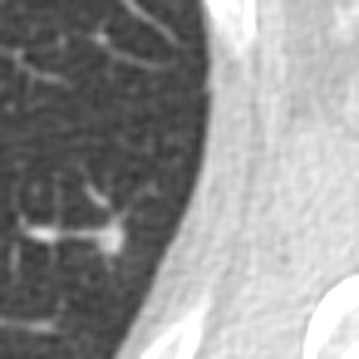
CT of the chest, magnified axial slice, lung window (level -500, width 1500 HU).
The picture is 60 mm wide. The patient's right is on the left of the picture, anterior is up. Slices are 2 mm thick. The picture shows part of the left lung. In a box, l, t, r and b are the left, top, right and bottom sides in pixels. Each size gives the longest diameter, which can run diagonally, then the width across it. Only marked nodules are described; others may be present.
{"findings": "A solid nodule is seen in the left lung; it measures about 0.7 x 0.4 cm on this slice.", "position": "It lies within l=103, t=221, r=127, b=260."}